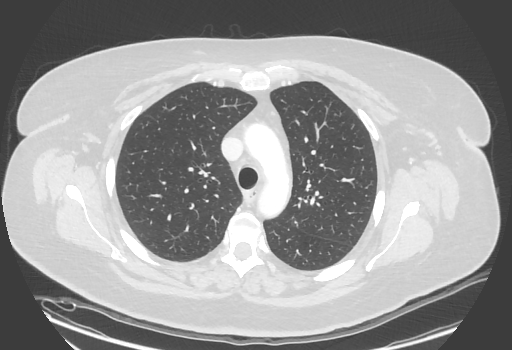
Thoracic CT, contrast-enhanced, axial slice, lung window.
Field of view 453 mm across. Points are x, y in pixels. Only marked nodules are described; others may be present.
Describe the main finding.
A lung nodule is seen in the left upper zone, posteriorly, away from the chest wall; it measures about 0.6 x 0.3 cm on this slice.
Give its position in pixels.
It lies at (296, 222).